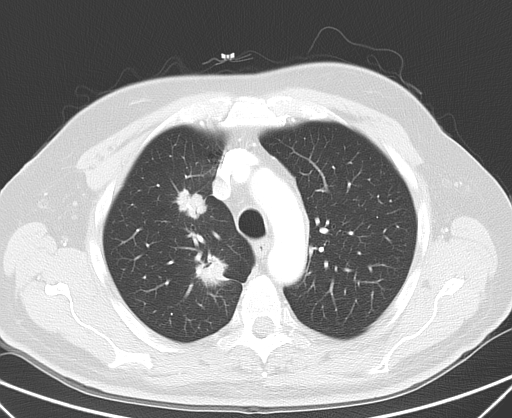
Thoracic CT, whole-chest slice followed by magnified views.
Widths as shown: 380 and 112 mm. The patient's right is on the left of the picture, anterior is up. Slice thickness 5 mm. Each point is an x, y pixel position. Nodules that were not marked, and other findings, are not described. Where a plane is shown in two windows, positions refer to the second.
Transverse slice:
This slice shows two pulmonary nodules. (1) 24 by 19 mm solid nodule in the right upper zone, at (195, 206). (2) 23 by 21 mm solid nodule in the right upper zone, surrounded by aerated lung, at (213, 275).
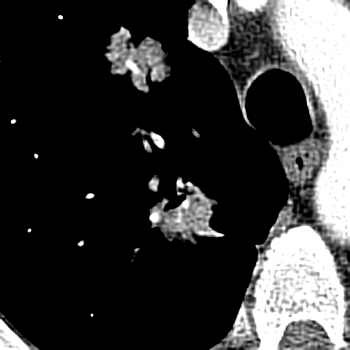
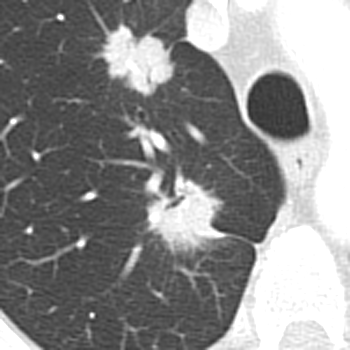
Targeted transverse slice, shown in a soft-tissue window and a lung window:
Two nodules are seen on this slice. (1) Solid nodule, 24 by 19 mm, at (148, 66). (2) Solid nodule, 23 by 21 mm, away from the chest wall, at (189, 226).
Conclusion: Two nodules are seen on these slices in the right lung.